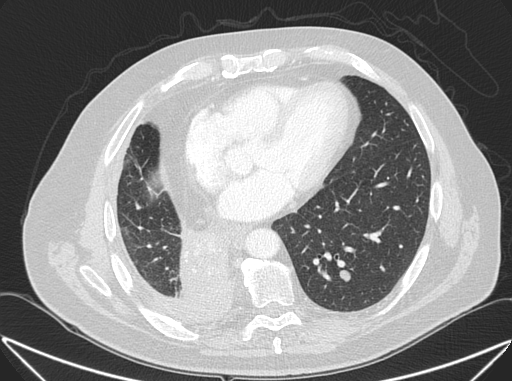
CT of the lungs with intravenous contrast, four axial slices from top to bottom, lung window settings.
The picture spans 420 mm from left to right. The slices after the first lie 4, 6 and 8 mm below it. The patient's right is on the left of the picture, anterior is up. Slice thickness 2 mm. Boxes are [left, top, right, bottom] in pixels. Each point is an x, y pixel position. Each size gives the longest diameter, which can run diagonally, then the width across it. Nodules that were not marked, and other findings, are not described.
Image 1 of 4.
A solid nodule is seen in the left basal zone, posterior, away from the chest wall; it measures about 10 by 8 mm on this slice. Location on the image: [340, 271, 350, 281].
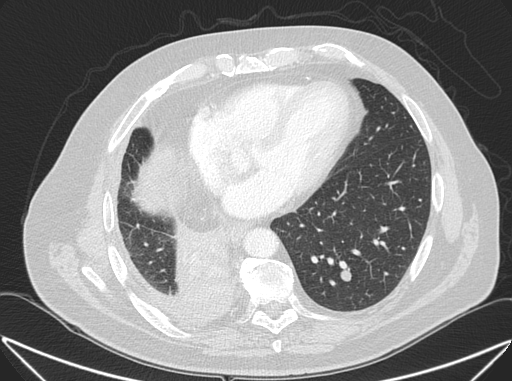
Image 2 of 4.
A solid nodule is seen in the left basal zone, posteriorly, away from the chest wall; it measures about 10 by 8 mm on this slice. It lies within [341, 270, 351, 281].
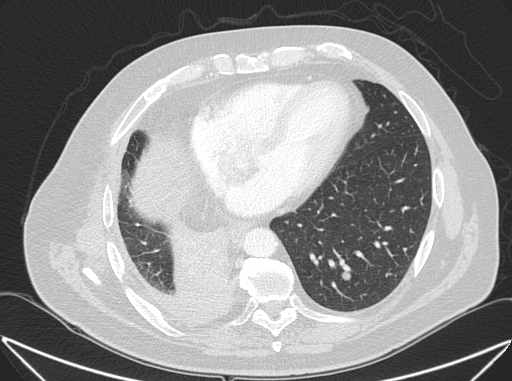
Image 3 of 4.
A solid nodule is seen in the left basal lung, posteriorly; it measures about 8 mm on this slice. Location on the image: [342, 272, 351, 280].
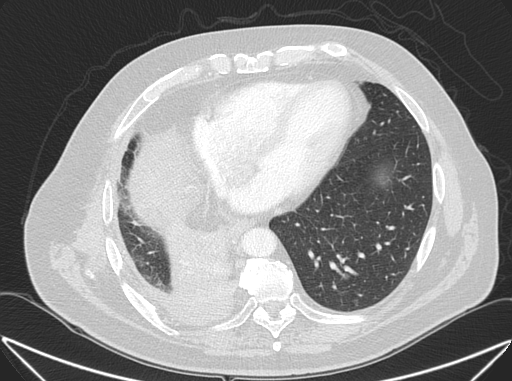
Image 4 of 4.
This slice shows a solid nodule of about 4 mm in the left basal zone, posterior. This slice passes near its lower edge. Position: (346, 277).
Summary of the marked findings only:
Solid nodule in the left basal zone, up to 10 mm on these images.